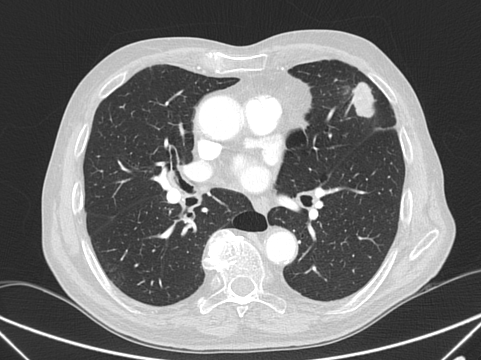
Chest CT, axial image, lung window settings.
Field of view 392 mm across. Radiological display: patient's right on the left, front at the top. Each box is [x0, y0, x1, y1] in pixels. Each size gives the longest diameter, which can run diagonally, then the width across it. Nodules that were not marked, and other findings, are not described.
Findings: Solid mass in the left lung, anteriorly, about 2.9 x 1.7 cm. It is larger on the slices above. Its bounding box is [353, 83, 373, 117].